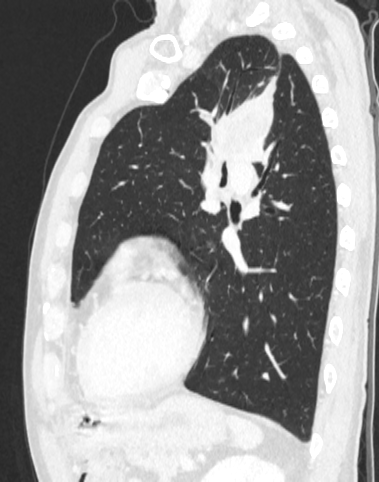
CT of the lungs with intravenous contrast, sagittal reconstruction, lung window (level -550, width 1400 HU).
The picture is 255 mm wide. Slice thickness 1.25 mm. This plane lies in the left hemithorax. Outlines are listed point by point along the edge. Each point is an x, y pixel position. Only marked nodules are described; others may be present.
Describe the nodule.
A solid lung mass is seen in the left upper lobe; it measures about 72 by 42 mm on this plane.
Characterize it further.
It is dense throughout, with no ground-glass part.
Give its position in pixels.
Its outline runs through 274,78 261,95 244,102 235,111 231,111 229,117 223,117 216,126 212,123 211,162 214,166 232,166 234,162 262,160 264,137 271,126.